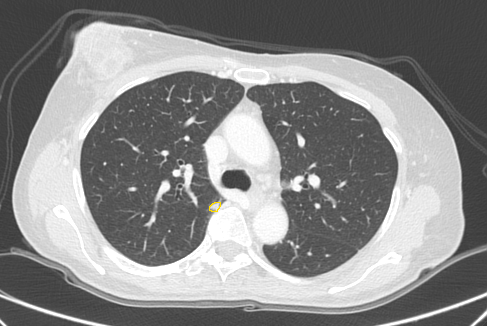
CT of the chest with intravenous contrast, transverse slice, lung window.
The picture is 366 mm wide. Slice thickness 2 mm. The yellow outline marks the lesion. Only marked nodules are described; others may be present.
- Findings: A nodule is seen in the upper zone of the right lung; it measures about 8 by 5 mm on this slice.